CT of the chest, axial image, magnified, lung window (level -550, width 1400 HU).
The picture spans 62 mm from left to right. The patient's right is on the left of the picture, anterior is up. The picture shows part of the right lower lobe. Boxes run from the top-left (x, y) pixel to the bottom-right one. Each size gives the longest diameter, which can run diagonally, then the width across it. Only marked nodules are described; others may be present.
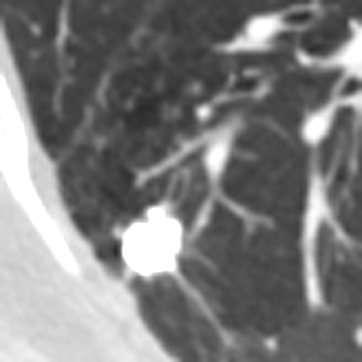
- Findings: Lung nodule in the right lower lobe, peripheral, about 1.3 x 1.2 cm.
- Position: It lies within (119, 207) to (184, 277).